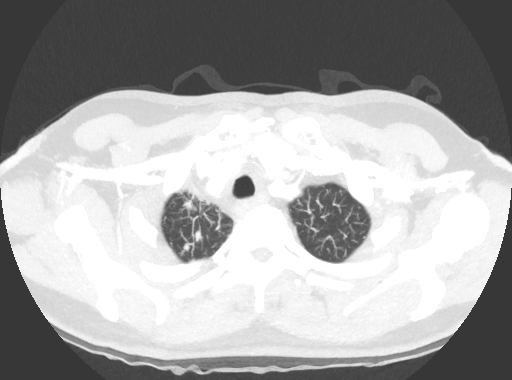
CT of the chest, contrast-enhanced, axial maximum intensity projection, 11 mm slab, lung window settings.
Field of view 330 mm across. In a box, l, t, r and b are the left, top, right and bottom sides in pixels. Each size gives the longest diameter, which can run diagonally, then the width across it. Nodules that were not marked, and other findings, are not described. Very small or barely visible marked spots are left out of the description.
This projection shows at least three nodules. (1) Irregular nodule or cluster of touching nodules, 8 x 6 mm, in the right apical zone, posterior, within l=182, t=243, r=194, b=251. (2) Solid pulmonary nodule, 10 x 8 mm, in the right apical zone, within l=182, t=202, r=197, b=213. (3) 10 x 6 mm solid pulmonary nodule in the apical zone of the right lung, within l=194, t=229, r=203, b=244.